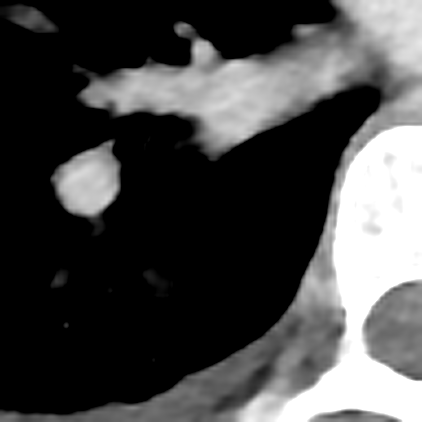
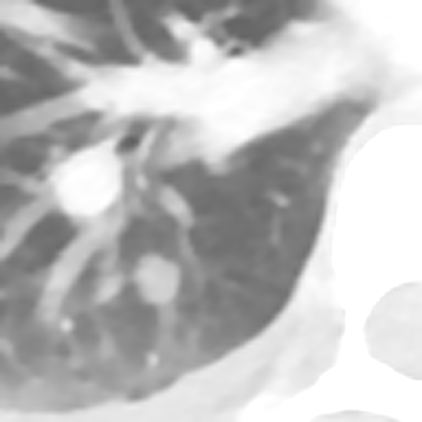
Chest CT, targeted transverse slice, mediastinal window, then lung window.
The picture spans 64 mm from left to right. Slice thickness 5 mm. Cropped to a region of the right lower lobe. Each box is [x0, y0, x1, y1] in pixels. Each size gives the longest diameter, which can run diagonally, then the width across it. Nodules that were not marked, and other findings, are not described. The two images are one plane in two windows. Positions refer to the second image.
FINDINGS: A round lung nodule is seen in the right lower lobe, peripheral; it measures about 0.9 x 0.8 cm on this slice. Its bounding box is [132, 255, 184, 311].
IMPRESSION: Lung nodule in the right lower lobe, mean diameter 0.8 cm.